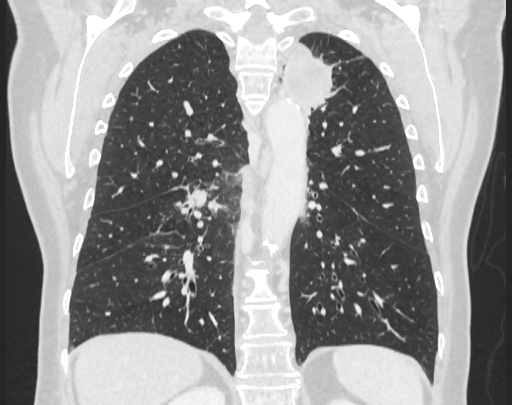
CT of the lungs, coronal reformat, lung window settings.
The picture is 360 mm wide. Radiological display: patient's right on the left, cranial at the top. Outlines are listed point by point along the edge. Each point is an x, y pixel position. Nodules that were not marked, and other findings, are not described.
Description: A solid mass is seen in the upper zone of the left lung; it measures about 5.0 x 3.5 cm on this plane. Its edge follows 295,43 284,57 283,79 289,97 308,113 312,106 323,104 326,94 330,93 331,66 314,59 306,46.
IMPRESSION: 5.0 cm solid mass in the left upper lung.